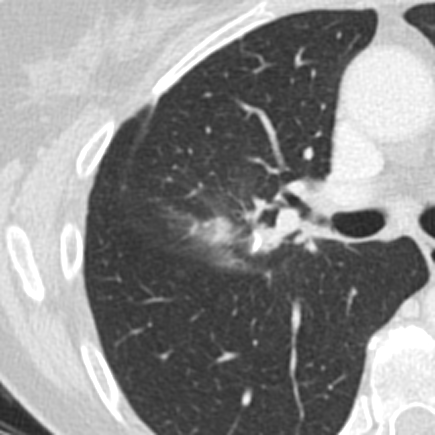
Chest CT, targeted axial slice, lung window.
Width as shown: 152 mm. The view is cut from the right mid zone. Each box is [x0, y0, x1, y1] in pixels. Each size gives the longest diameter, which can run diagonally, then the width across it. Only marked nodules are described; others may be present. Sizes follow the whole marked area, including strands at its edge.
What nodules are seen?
This slice shows two pulmonary nodules. (1) Solid nodule, 1.9 x 1.2 cm, in the right mid lung, within [202, 218, 238, 267]. (2) 1.0 x 1.0 cm solid lesion in the right lung, within [261, 224, 283, 252].